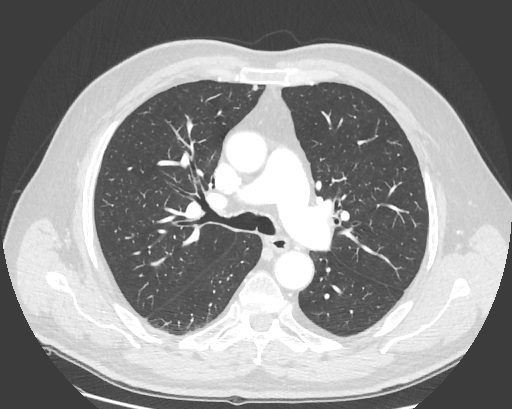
Chest CT with intravenous contrast, axial image, lung window.
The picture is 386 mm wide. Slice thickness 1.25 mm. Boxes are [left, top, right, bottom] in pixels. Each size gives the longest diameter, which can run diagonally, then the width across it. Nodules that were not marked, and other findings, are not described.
- Findings: This slice shows two pulmonary nodules. (1) Solid lung nodule, 10 x 5 mm, in the right lung, anterior, surrounded by aerated lung, within [186, 118, 192, 131]. (2) 9 x 5 mm solid lung nodule, anteriorly, abutting the pleura, within [250, 84, 258, 92].
- Impression: Multiple pulmonary nodules, up to 10 mm here.